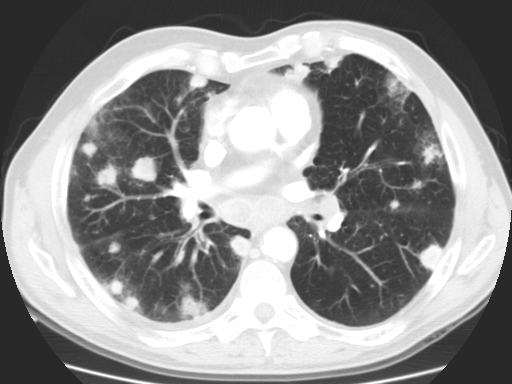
Chest CT with intravenous contrast, axial slice, lung window (level -550, width 1400 HU).
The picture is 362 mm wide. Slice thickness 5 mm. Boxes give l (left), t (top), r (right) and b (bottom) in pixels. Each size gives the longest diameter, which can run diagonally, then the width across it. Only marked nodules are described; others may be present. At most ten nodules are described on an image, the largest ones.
- Findings: This slice shows many nodules. (1) 1.2 x 1.1 cm lung nodule in the mid zone of the right lung, subpleural, within l=83, t=141, r=96, b=157. (2) 1.4 x 1.3 cm lung nodule in the right mid zone, surrounded by aerated lung, within l=100, t=167, r=116, b=185. (3) 1.2 x 1.1 cm solid lung nodule in the right lung, posterior, within l=110, t=279, r=124, b=294. (4) Lung nodule, 1.9 x 1.6 cm, in the right mid zone, surrounded by aerated lung, within l=132, t=157, r=155, b=179. (5) Lung nodule, 1.7 x 1.3 cm, in the right mid zone, posterior, within l=182, t=297, r=204, b=314. (6) Lung nodule, 1.5 x 1.4 cm, in the right mid zone, posterior, against the mediastinum or hilum, within l=231, t=235, r=250, b=255. (7) Lung nodule, 1.5 x 1.0 cm, in the mid zone of the left lung, anteriorly, within l=325, t=57, r=343, b=72. (8) 1.8 x 1.3 cm lung nodule in the mid zone of the left lung, anterior, within l=385, t=78, r=406, b=98. (9) 1.8 x 1.2 cm lung nodule in the mid zone of the left lung, posteriorly, in contact with the chest wall pleura, within l=420, t=245, r=440, b=268. (10) Lung nodule, 1.9 x 1.4 cm, in the left mid lung, abutting the pleura, within l=421, t=138, r=440, b=163.